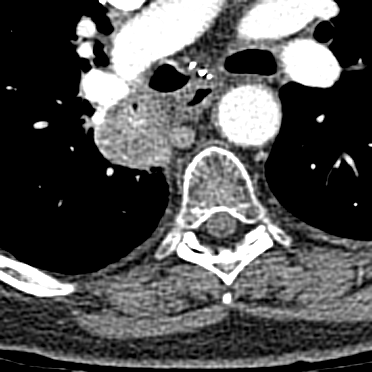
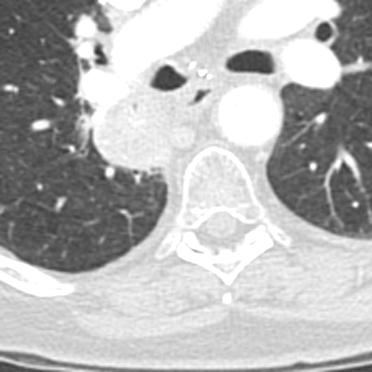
Chest CT, axial slice, magnified, mediastinal window, then lung window.
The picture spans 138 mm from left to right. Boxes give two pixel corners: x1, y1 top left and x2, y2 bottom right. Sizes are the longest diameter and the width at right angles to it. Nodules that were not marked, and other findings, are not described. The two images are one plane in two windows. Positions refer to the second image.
Description: A round solid mass is seen in the lung, against the mediastinum or hilum; it measures about 32 by 29 mm on this slice. It is dense throughout, with no ground-glass part. It is of soft-tissue attenuation, about 80 HU. Position: x1=96 y1=94 x2=172 y2=170.
Summary: 32 mm solid mass in the lung.